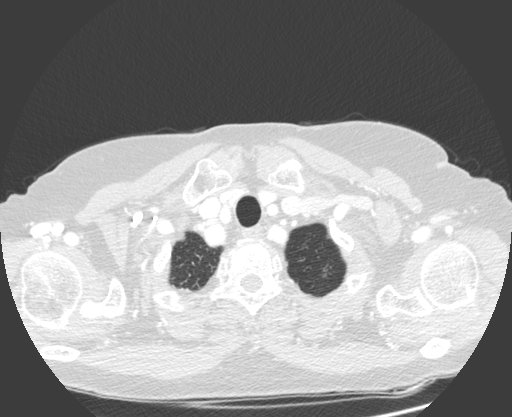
Thoracic CT, contrast-enhanced, series of four axial images, cranial to caudal, lung window (level -600, width 1600 HU).
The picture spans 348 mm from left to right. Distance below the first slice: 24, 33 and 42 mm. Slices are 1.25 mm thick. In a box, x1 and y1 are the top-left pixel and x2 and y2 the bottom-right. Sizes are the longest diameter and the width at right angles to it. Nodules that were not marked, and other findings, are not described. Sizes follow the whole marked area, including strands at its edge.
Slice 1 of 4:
No marked nodule on this slice.
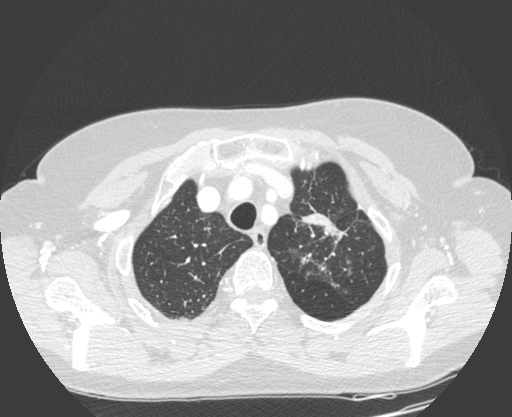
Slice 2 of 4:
This slice shows a solid mass of about 2.3 x 1.1 cm in the left upper lobe. It is larger on the slices below. Its bounding box is x1=302 y1=214 x2=334 y2=232.
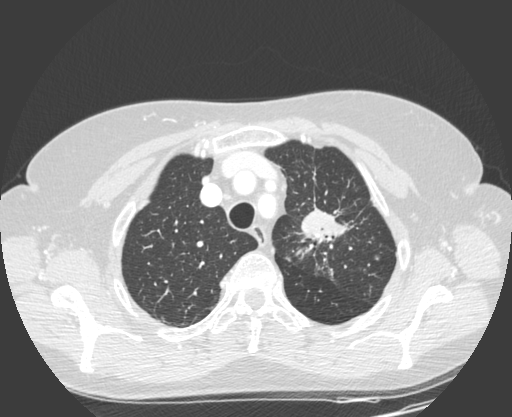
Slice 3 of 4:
There is a solid mass in the left upper lobe, away from the chest wall, measuring about 3.1 x 2.1 cm. It is of uniform soft-tissue density and hides the vessels within it. Position: x1=302 y1=209 x2=347 y2=239.
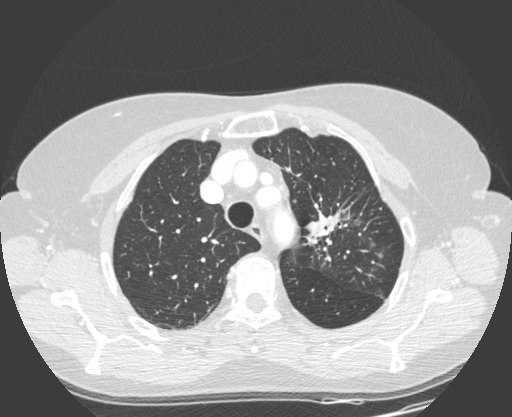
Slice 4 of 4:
Solid mass in the left upper lobe, about 2.3 x 0.9 cm. This slice passes near its lower edge. Its bounding box is x1=308 y1=214 x2=338 y2=233.
Conclusion: Solid mass in the left upper lobe. It is 3.1 x 2.1 cm at its widest and spans 24 mm craniocaudally.